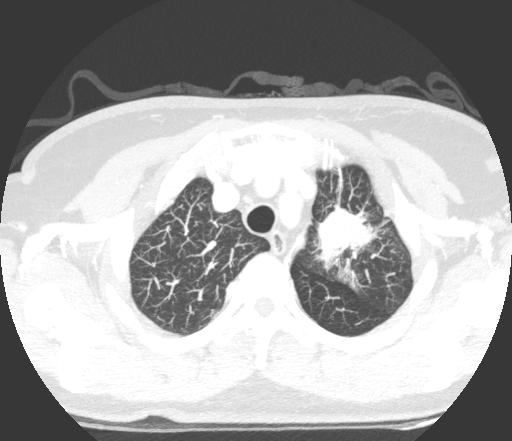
Chest CT, axial maximum intensity projection, 9 mm slab, lung window (level -600, width 1500 HU).
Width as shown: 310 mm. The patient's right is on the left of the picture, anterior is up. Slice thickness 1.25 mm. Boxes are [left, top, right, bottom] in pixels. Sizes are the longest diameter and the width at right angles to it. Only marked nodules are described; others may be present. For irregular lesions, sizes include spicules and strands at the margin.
There is an irregular solid mass in the left upper lobe, measuring about 39 by 31 mm. Position: [318, 205, 375, 261].